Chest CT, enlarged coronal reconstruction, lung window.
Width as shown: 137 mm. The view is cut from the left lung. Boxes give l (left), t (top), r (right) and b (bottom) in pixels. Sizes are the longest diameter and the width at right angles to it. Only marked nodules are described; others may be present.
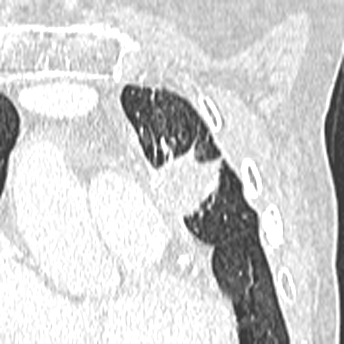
Findings: This plane shows an irregularly shaped solid lung mass of about 31 x 23 mm in the left lung. It lies within l=149, t=156, r=221, b=216.